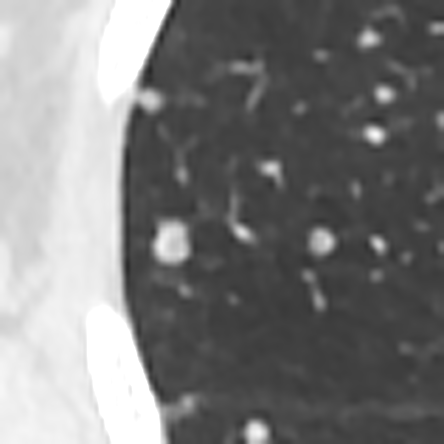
Thoracic CT, transverse slice, magnified, lung window (level -550, width 1400 HU).
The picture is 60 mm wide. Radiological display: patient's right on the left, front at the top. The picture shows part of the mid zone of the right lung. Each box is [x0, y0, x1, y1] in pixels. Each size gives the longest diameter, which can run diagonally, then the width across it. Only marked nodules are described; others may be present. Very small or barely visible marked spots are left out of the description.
This slice shows at least three nodules. (1) 5 mm lung nodule in the right lung, abutting the pleura, within [135, 90, 171, 115]. (2) Lesion, 8 mm, in the mid zone of the right lung, subpleural, within [152, 214, 196, 269]. (3) 5 mm lung nodule in the right lung, surrounded by aerated lung, within [309, 230, 341, 263].